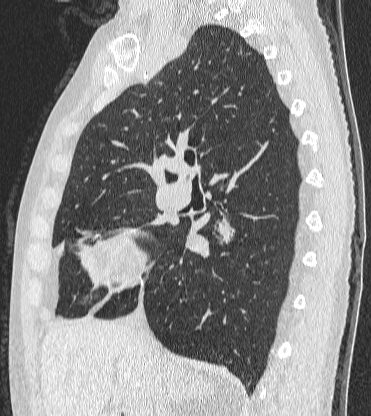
CT of the lungs, sagittal reformat, lung window.
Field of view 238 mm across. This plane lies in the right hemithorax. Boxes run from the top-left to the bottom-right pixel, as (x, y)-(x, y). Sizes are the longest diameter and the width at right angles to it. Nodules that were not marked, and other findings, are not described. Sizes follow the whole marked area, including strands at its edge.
On this image: Lung nodule in the right lung, about 16 by 13 mm. Position: (215, 219)-(235, 243).
Summary: Right lung: lung nodule, 16 mm.